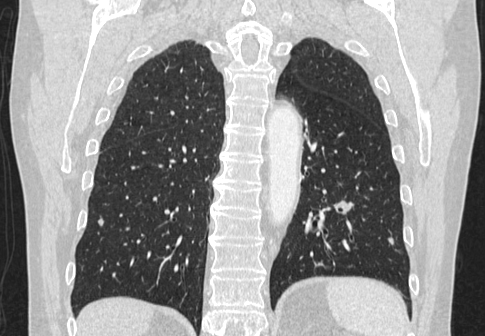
Chest CT, coronal reformatted image, lung window.
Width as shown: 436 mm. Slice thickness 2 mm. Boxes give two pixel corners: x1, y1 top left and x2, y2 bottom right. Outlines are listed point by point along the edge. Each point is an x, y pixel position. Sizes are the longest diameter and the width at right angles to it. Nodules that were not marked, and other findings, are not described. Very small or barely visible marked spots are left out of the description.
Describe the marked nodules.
This plane shows at least two nodules. (1) 1.6 x 1.3 cm solid lung nodule in the left lower lobe, outline 341,200 339,203 334,205 338,213 345,214 351,208 351,206 349,206 346,203 345,200. (2) Lung nodule, 0.8 x 0.5 cm, in the left lower lobe, within x1=388 y1=237 x2=395 y2=244.